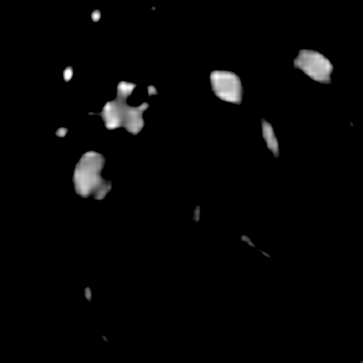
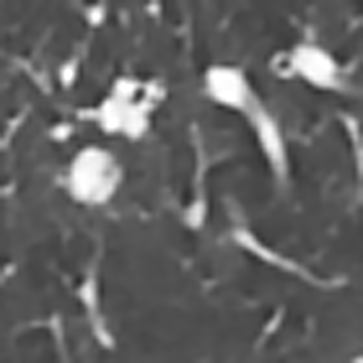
Chest CT, enlarged axial slice, mediastinal window, then lung window.
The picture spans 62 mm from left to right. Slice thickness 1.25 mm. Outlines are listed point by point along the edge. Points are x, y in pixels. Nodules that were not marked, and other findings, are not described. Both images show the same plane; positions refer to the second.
Round solid nodule in the lung, surrounded by aerated lung, about 1.0 x 0.9 cm. It is dense throughout, with no ground-glass part. Its outline runs through (83, 150) (74, 156) (67, 180) (85, 206) (95, 206) (117, 190) (118, 169) (111, 156).